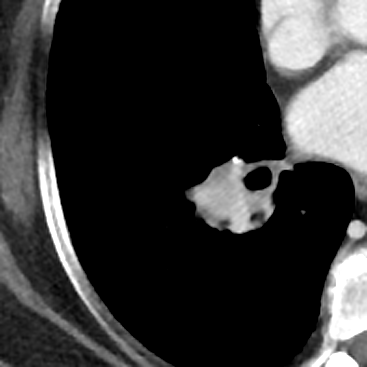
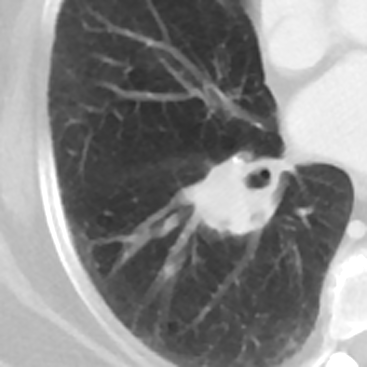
CT of the chest, targeted axial image, mediastinal window, then lung window.
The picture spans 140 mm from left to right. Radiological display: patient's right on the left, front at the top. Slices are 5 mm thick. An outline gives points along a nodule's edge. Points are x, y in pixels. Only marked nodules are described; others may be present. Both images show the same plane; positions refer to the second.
Description: A solid mass is seen in the lung; it measures about 36 x 32 mm on this slice. On the soft-tissue window it remains visible, about 80 HU. Its outline runs through 251,151 234,153 202,183 181,194 182,202 199,219 229,234 261,226 273,195 272,188 249,190 243,184 243,178 258,169.
Impression: 36 mm solid mass in the lung.